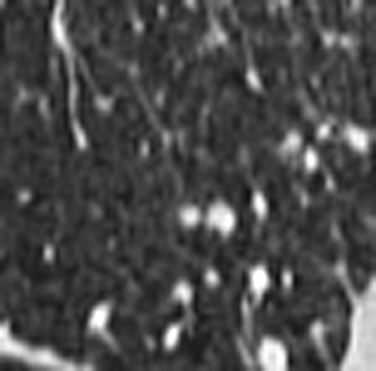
Thoracic CT, magnified coronal reformat, lung window (level -450, width 1500 HU).
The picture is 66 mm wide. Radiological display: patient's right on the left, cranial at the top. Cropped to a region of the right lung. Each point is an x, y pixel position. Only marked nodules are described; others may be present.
On this image: This plane shows a nodule of about 0.6 x 0.5 cm in the right lung. Location on the image: (222, 219).
IMPRESSION: Nodule in the right lung, 0.6 cm in average diameter.